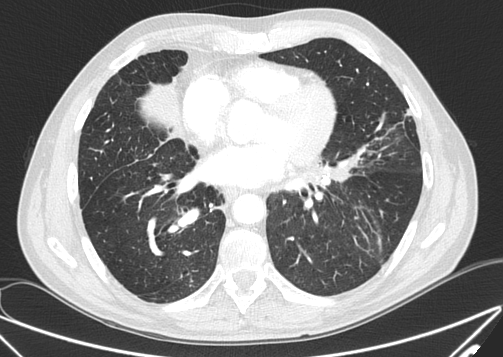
Thoracic CT with intravenous contrast, an overview slice, then enlarged views.
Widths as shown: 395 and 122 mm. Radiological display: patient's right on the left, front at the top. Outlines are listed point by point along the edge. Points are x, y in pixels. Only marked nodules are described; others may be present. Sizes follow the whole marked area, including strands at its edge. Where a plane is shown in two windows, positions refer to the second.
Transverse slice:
Solid nodule in the left lung, about 28 x 13 mm. Its edge follows 358,154 357,153 351,158 349,163 345,167 338,166 333,170 331,177 340,183 343,183 352,175 348,171 350,168 357,167 357,160 359,159.
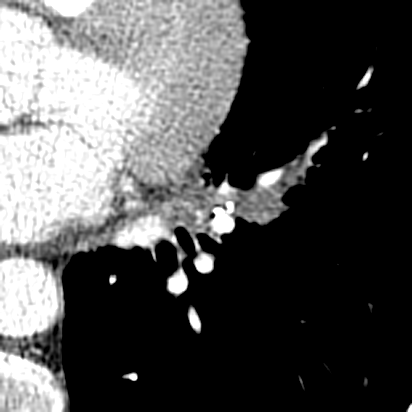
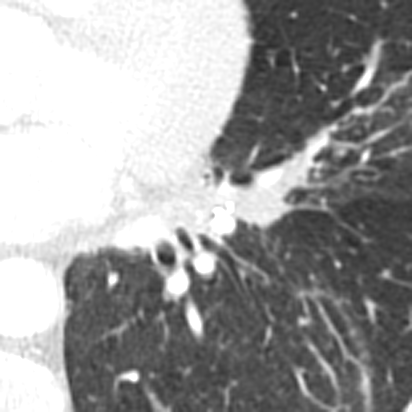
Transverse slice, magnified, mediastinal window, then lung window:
An irregularly shaped solid nodule is seen in the left lung; it measures about 28 x 13 mm on this slice. On the soft-tissue window it remains visible, about 20 HU. Its outline runs through 309,151 304,151 290,163 284,177 276,185 255,184 239,198 237,214 261,230 269,230 294,208 284,198 289,190 307,187 307,170 313,164.
IMPRESSION: Solid nodule in the left lung, up to 28 mm on these images.